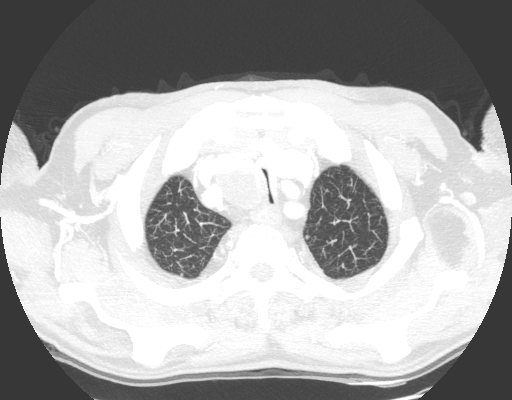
CT of the chest with intravenous contrast, axial maximum intensity projection, 10 mm slab, lung window (level -600, width 1500 HU).
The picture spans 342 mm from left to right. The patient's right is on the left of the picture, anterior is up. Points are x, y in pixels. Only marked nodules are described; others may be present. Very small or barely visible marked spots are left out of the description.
{"findings": "A nodule is seen in the right upper lobe, posterior; it measures about 4 mm on this projection.", "position": "(181, 274).", "impression": "Right upper lobe: nodule, 4 mm."}